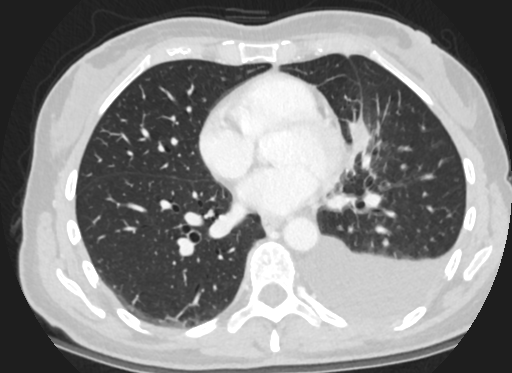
Chest CT with intravenous contrast, transverse slice, lung window settings.
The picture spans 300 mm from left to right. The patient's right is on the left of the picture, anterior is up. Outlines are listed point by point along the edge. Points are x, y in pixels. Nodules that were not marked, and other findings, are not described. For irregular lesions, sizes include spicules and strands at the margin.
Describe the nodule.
Solid mass in the left lung, about 2.8 x 1.4 cm. It is larger on the slices above.
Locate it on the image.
Its edge follows 362,110 359,119 355,123 349,123 352,133 351,146 356,156 360,151 365,149 370,138 365,127.